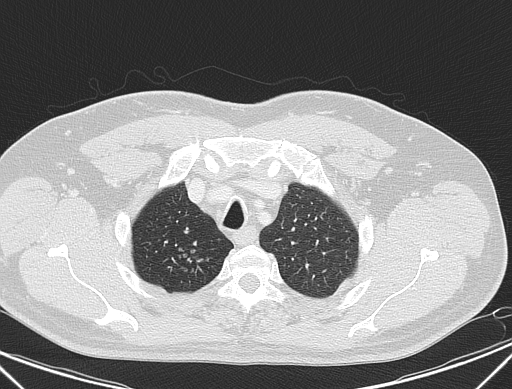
CT of the lungs with intravenous contrast, transverse slice, lung window settings.
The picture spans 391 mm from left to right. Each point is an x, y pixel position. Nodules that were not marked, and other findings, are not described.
This slice shows five pulmonary nodules. (1) Subsolid lesion, 4 mm, in the right upper lung, at (180, 256). (2) 5 by 3 mm subsolid lesion in the upper zone of the right lung, at (180, 249). (3) 6 by 4 mm nodule in the right apical lung, posterior, at (184, 269). (4) 5 mm subsolid lesion in the right upper zone, at (185, 256). (5) 5 mm subsolid lesion in the upper zone of the right lung, at (193, 251).